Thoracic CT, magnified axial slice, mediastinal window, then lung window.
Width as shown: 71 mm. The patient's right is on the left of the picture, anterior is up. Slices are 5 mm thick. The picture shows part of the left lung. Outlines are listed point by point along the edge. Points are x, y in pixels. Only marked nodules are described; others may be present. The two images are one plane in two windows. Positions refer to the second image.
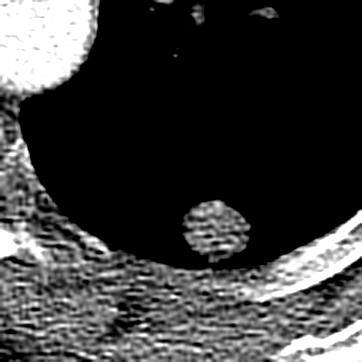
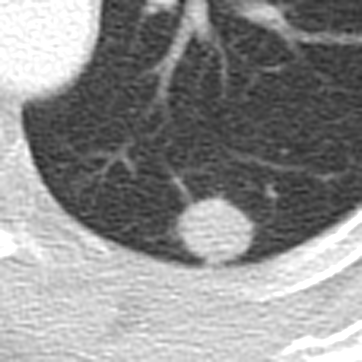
FINDINGS: There is a solid pulmonary nodule in the left lung, in contact with the chest wall pleura, measuring about 1.6 x 1.3 cm. It is dense throughout, with no ground-glass part. Its edge follows 178,217 182,247 207,265 238,266 249,256 256,223 241,211 208,200.
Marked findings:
1.6 cm solid pulmonary nodule in the left lung.